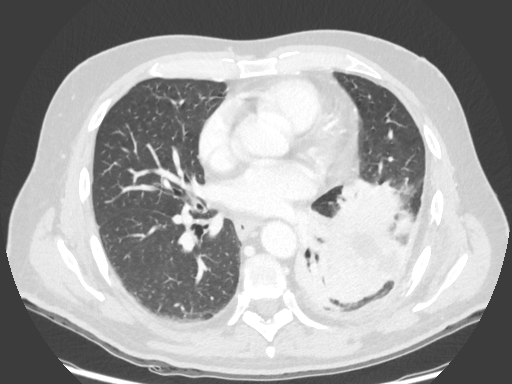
Chest CT, contrast-enhanced, transverse slice, lung window (level -600, width 1600 HU).
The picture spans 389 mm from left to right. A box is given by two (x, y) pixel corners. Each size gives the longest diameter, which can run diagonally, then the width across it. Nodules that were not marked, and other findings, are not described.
FINDINGS: There is a solid lung mass in the left lung, measuring about 108 x 84 mm. It lies within (297, 181)-(410, 310).